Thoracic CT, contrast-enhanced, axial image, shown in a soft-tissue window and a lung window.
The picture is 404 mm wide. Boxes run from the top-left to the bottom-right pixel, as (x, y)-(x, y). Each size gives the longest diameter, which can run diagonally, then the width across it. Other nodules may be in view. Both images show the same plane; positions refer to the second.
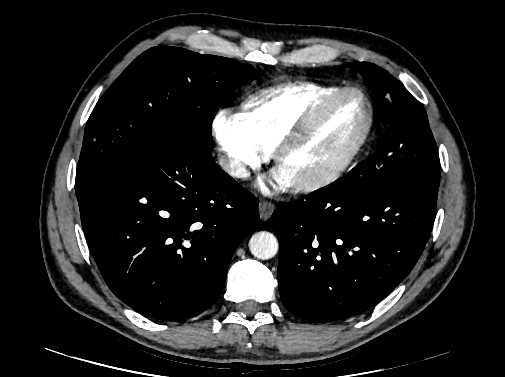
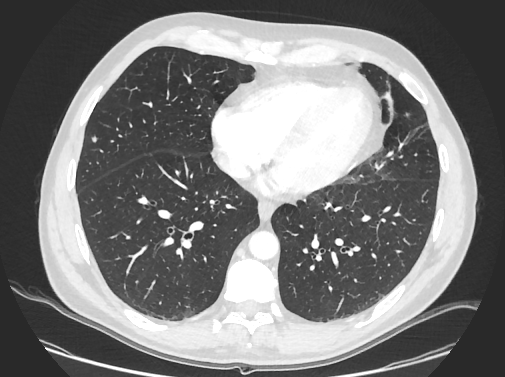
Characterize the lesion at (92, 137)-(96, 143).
Lung nodule in the right lower zone, close to the pleura, about 5 mm.